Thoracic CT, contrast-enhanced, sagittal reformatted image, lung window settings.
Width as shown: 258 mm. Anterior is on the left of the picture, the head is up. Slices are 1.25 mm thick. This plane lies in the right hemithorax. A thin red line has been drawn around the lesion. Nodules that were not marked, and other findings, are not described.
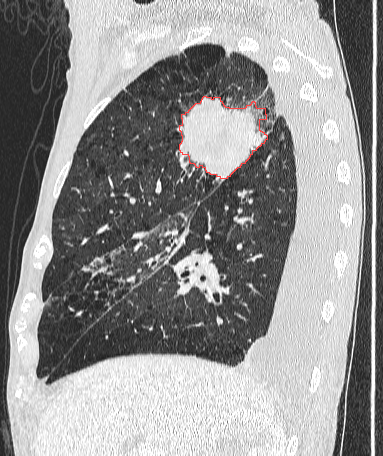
Description: A solid mass is seen in the right upper lobe; it measures about 6.3 x 5.5 cm on this plane.
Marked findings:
Solid mass in the right upper lobe, 6.3 cm.